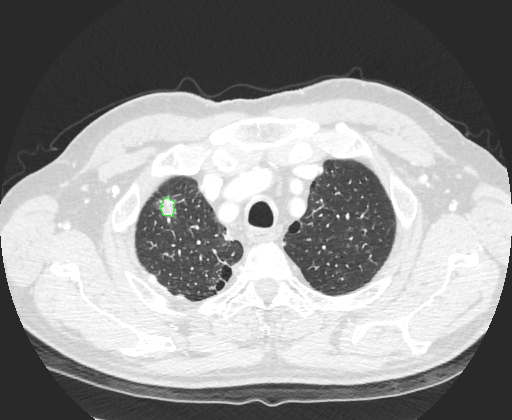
Chest CT with intravenous contrast, axial image, lung window.
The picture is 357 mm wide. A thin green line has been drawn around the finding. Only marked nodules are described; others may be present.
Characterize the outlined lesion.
This slice shows a solid nodule of about 13 x 10 mm in the right upper lobe, anteriorly.
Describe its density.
It is dense throughout, with no ground-glass part.